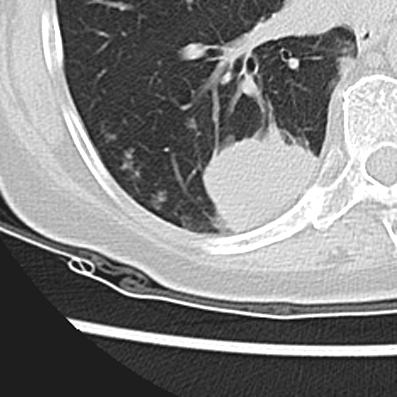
Thoracic CT, axial image, magnified, lung window (level -450, width 1500 HU).
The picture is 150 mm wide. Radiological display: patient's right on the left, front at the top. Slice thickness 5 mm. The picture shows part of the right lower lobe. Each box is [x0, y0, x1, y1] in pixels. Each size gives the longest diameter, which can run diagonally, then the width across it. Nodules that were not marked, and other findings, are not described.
FINDINGS: Four lesions are seen on this slice. (1) Pulmonary nodule, 10 by 5 mm, in the right lung, peripheral, within [122, 146, 133, 172]. (2) Pulmonary nodule, 7 by 4 mm, in the right lung, close to the pleura, within [153, 192, 167, 208]. (3) 47 by 37 mm solid mass in the right lower lobe, within [202, 124, 316, 235]. (4) 8 by 5 mm pulmonary nodule in the right lung, within [336, 58, 353, 75].
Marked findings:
Multiple pulmonary lesions, up to 47 mm here.